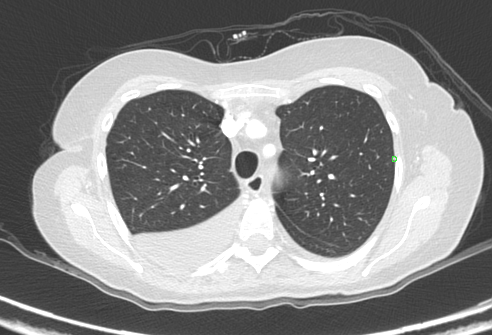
Chest CT with intravenous contrast, axial image through the upper lungs, lung window settings.
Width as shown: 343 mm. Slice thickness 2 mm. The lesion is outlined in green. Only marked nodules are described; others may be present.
Nodule in the upper zone of the left lung, against the costal pleura, about 3 mm.